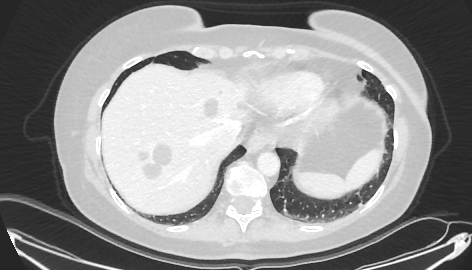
Thoracic CT with intravenous contrast, an overview slice, then enlarged views.
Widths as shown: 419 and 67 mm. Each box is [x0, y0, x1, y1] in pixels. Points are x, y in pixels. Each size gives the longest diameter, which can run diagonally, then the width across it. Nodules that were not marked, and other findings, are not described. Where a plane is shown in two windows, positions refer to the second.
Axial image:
A nodule is seen in the left lower lobe, posterior, in contact with the chest wall pleura; it measures about 5 mm on this slice. Position: (360, 204).
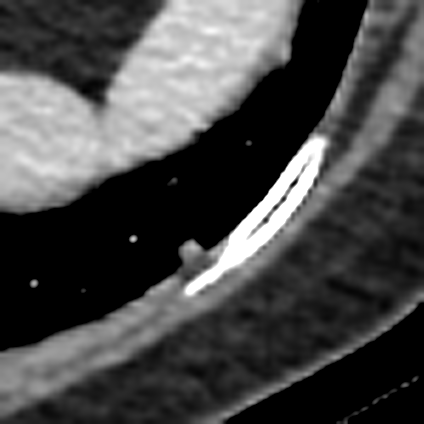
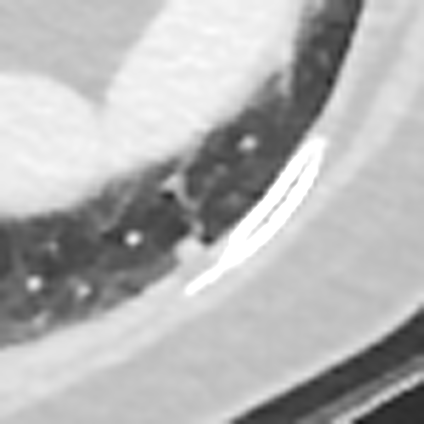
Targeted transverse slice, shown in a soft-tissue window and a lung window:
There is a nodule in the lung, against the costal pleura, measuring about 5 mm. Location on the image: [175, 232, 202, 259].
IMPRESSION: Nodule in the left lower lobe, up to 5 mm on these images.